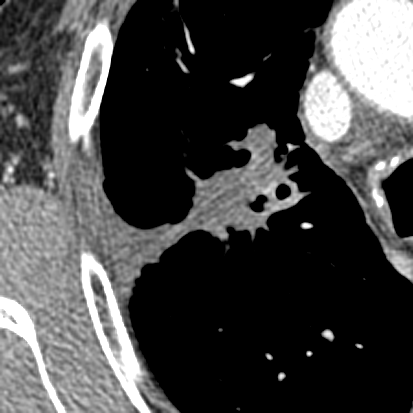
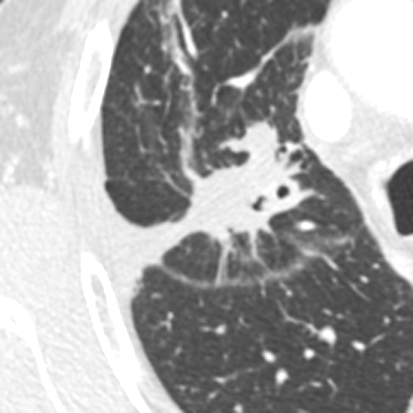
CT of the chest, axial image, magnified, mediastinal window, then lung window.
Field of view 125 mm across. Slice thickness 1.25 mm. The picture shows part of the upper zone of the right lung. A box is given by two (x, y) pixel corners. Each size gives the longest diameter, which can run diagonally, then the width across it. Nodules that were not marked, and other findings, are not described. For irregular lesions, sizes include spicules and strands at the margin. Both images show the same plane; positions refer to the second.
- Findings: Irregular solid mass in the upper zone of the right lung, abutting the pleura, about 74 x 60 mm.
- Appearance: A small air space lies inside it, an air bronchogram or a cavity.
- Position: (99, 123)-(308, 325).
- Impression: 74 mm solid mass in the right upper zone. A lung mass over 3 cm is treated as cancer until proven otherwise and usually needs PET/CT and tissue sampling.